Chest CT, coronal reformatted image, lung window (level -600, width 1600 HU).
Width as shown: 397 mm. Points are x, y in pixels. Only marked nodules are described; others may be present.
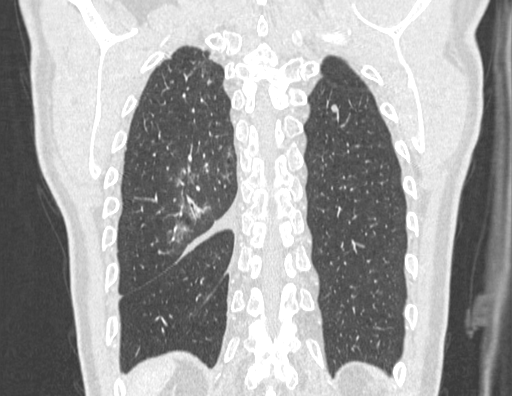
There is a solid nodule in the left upper zone, measuring about 0.6 x 0.4 cm. It is dense throughout, with no ground-glass part. Position: (334, 107).